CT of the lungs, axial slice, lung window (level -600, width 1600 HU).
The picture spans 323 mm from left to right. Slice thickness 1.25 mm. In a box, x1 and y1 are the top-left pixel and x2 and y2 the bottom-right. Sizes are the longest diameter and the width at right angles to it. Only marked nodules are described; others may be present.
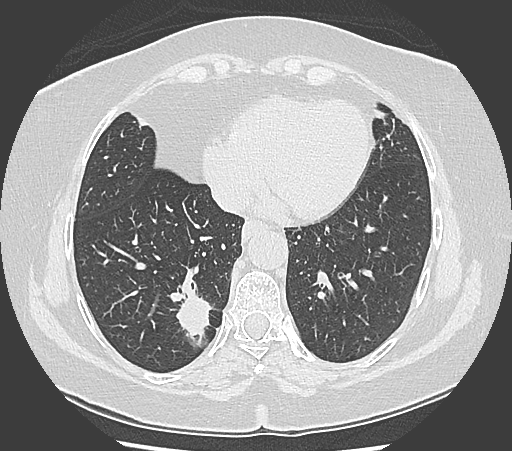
On this image: Solid nodule in the right lower lobe, posterior, about 2.6 x 2.2 cm. It is of uniform soft-tissue density and hides the vessels within it. It lies within x1=177 y1=295 x2=211 y2=336.
Conclusion: Solid nodule in the right lower lobe, 2.6 cm.